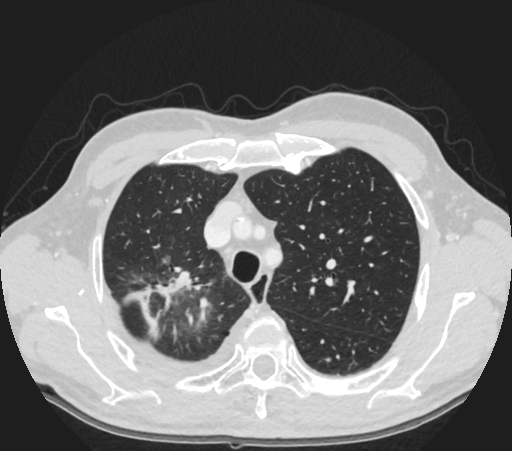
CT of the chest with intravenous contrast, series of six axial images, cranial to caudal, lung window (level -450, width 1500 HU).
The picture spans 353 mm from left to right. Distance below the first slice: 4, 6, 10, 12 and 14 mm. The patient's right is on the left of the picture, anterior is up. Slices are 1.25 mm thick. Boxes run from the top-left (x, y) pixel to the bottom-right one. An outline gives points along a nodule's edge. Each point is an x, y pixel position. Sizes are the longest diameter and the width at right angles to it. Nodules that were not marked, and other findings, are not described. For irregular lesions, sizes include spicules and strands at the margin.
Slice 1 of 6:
At least two lesions are seen on this slice. (1) Group of merging nodules or irregular mass, 42 x 31 mm, in the right upper lung, within (124, 286) to (181, 334). (2) Ground-glass pulmonary nodule, 7 x 5 mm, in the right upper zone, surrounded by aerated lung, within (164, 256) to (171, 265).
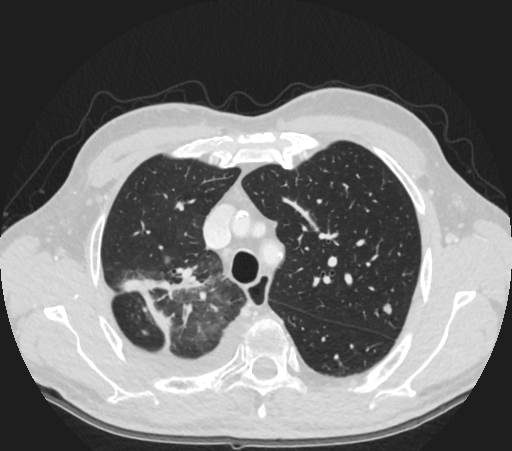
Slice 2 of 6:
At least three lesions are seen on this slice. (1) 57 x 47 mm irregular mass or group of merging nodules in the right upper zone, outline 129,280 124,290 127,293 140,294 165,337 162,350 168,352 171,320 161,310 156,310 150,291 177,291 198,285 188,281 169,285 149,280. (2) Ground-glass pulmonary nodule, 6 x 3 mm, in the right upper lung, at (167, 262). (3) Pulmonary nodule, 6 mm, in the left upper zone, within (384, 306) to (390, 313).
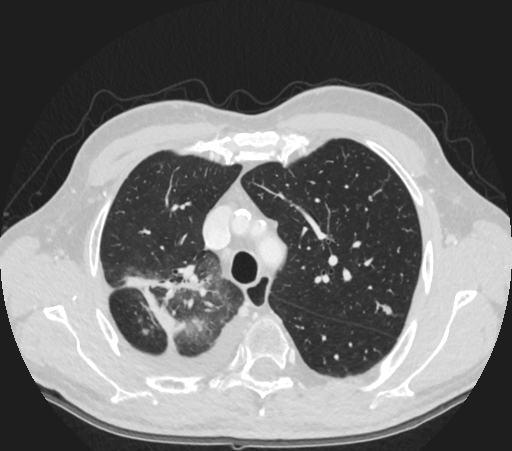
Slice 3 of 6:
This slice shows at least two lesions. (1) Group of merging nodules or irregular mass, 61 x 44 mm, in the upper zone of the right lung, within (126, 278) to (200, 353). (2) 3 mm pulmonary nodule in the left upper zone, at (386, 308).
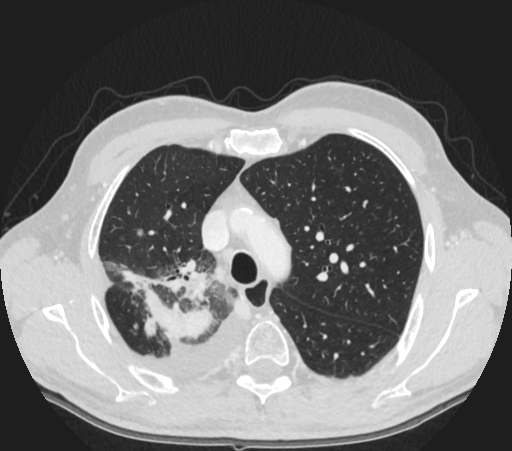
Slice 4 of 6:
This slice shows at least three lesions. (1) Pulmonary nodule, 4 mm, in the right upper zone, posterior, peripheral, at (135, 326). (2) 6 mm pulmonary nodule in the right upper zone, surrounded by aerated lung, at (140, 232). (3) 70 x 60 mm irregular mass or group of merging nodules in the upper zone of the right lung, within (124, 272) to (210, 349).
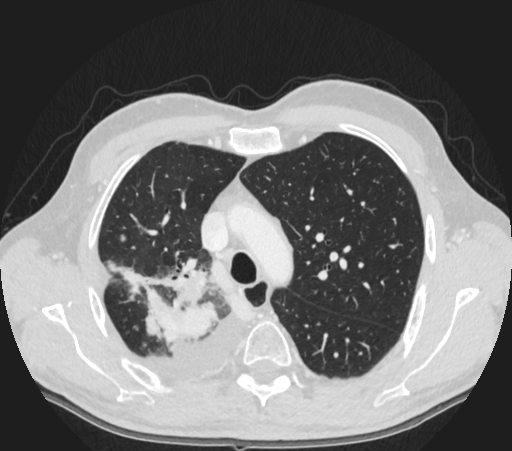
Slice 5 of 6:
This slice shows at least three lesions. (1) 5 mm pulmonary nodule in the right upper lung, away from the chest wall, at (123, 237). (2) 4 mm pulmonary nodule in the upper zone of the right lung, posteriorly, at (144, 345). (3) Group of merging nodules or irregular mass, 86 x 58 mm, in the upper zone of the right lung, against the mediastinum or hilum, within (108, 262) to (218, 344).
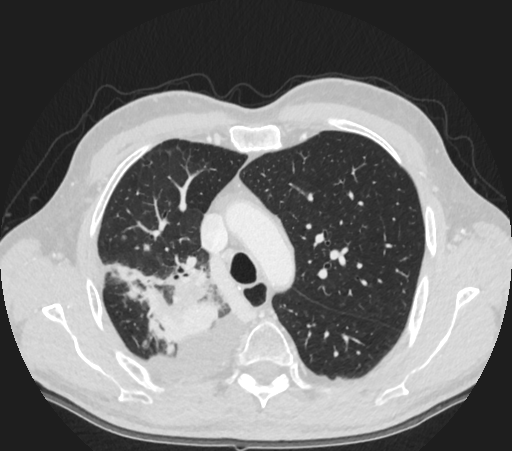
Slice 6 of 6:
At least three lesions are seen on this slice. (1) 4 mm pulmonary nodule in the right upper zone, at (123, 237). (2) 5 mm pulmonary nodule in the upper zone of the right lung, surrounded by aerated lung, at (146, 247). (3) 78 x 61 mm irregular mass or group of merging nodules in the upper zone of the right lung, against the mediastinum or hilum, within (117, 264) to (219, 354).
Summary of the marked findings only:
Multiple pulmonary lesions in both lungs.